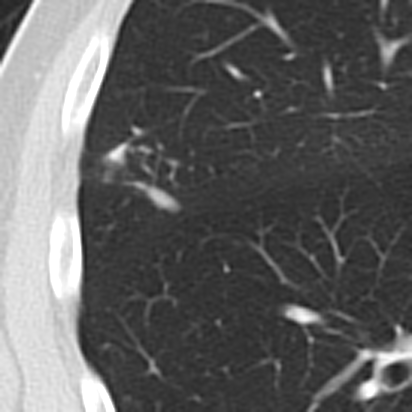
CT of the lungs, magnified axial slice, lung window.
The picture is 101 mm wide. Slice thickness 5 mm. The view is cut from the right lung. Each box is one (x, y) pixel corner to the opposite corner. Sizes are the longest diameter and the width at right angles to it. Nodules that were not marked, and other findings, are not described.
There are two pulmonary nodules on this slice. (1) Lung nodule, 7 by 5 mm, in the right lung, within (108, 144) to (133, 168). (2) 14 by 4 mm lung nodule in the right lung, within (133, 182) to (181, 217).